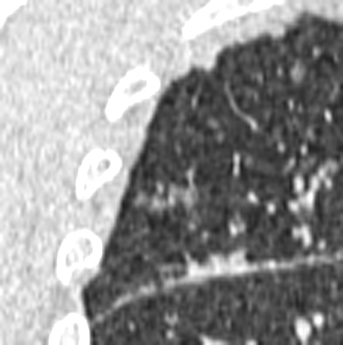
Chest CT, enlarged coronal reformatted image, lung window (level -500, width 1500 HU).
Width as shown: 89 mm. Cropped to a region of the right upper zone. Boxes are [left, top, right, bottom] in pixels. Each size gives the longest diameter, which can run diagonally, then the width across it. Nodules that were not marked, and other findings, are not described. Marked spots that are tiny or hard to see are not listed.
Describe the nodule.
This plane shows a pulmonary nodule of about 7 x 4 mm in the right upper zone.
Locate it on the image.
It lies within [172, 187, 197, 201].